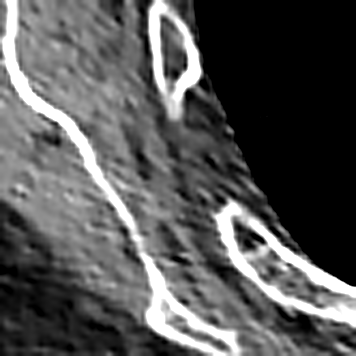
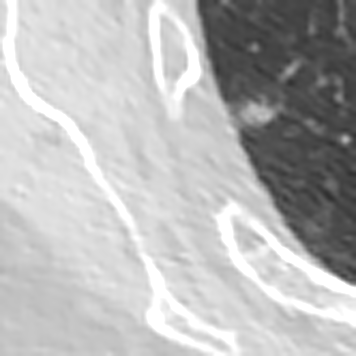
Chest CT, multiplanar views of a lung nodule.
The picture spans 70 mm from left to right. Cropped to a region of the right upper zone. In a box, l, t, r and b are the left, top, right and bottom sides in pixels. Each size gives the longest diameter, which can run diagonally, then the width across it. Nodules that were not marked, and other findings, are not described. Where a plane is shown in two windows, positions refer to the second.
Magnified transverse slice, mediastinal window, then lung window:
There is a lung nodule in the right upper zone, peripheral, measuring about 5 mm. It lies within l=249, t=107, r=273, b=127.
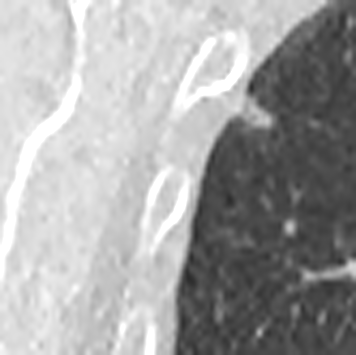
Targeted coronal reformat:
An elongated lung nodule is seen in the right upper lung; it measures about 7 by 3 mm on this plane. Its bounding box is l=241, t=102, r=272, b=126.
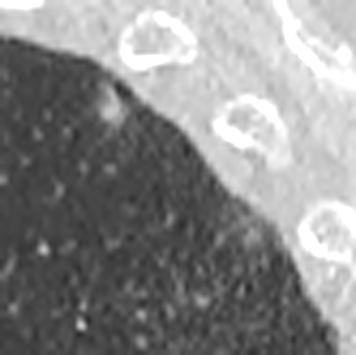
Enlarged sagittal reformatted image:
There is a lung nodule in the right upper lung, measuring about 4 mm. Position: l=107, t=101, r=123, b=119.
Conclusion: Lung nodule in the upper zone of the right lung, up to 7 mm on these images.